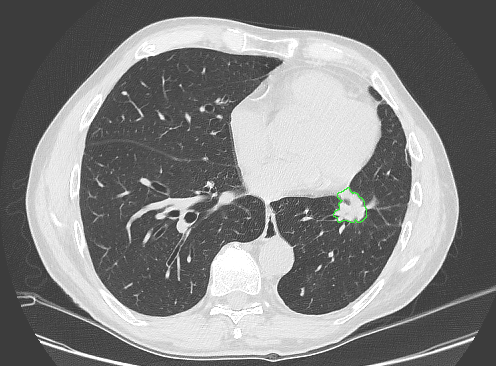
Thoracic CT, axial image through the lower lungs, lung window settings.
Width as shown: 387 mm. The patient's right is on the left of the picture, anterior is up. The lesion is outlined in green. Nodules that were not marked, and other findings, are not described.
- Findings: There is an irregular solid nodule in the left lower lobe, measuring about 28 by 25 mm.
- Impression: Solid nodule in the left lower lobe, 28 mm.